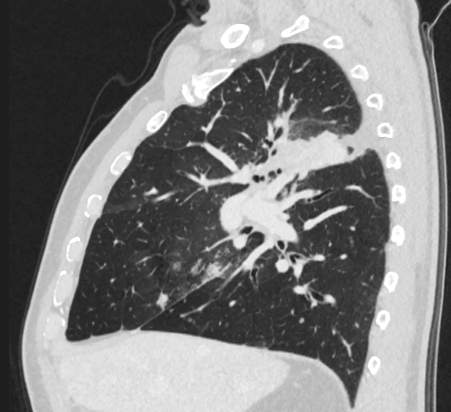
Chest CT, contrast-enhanced, sagittal reformat, lung window settings.
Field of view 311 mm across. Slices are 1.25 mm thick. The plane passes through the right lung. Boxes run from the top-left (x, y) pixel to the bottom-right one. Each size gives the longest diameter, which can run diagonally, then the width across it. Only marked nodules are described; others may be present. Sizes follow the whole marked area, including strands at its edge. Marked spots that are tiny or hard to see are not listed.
A group of merging nodules or irregular mass is seen in the right upper zone; it measures about 65 by 44 mm on this plane. Location on the image: (262, 119) to (355, 182).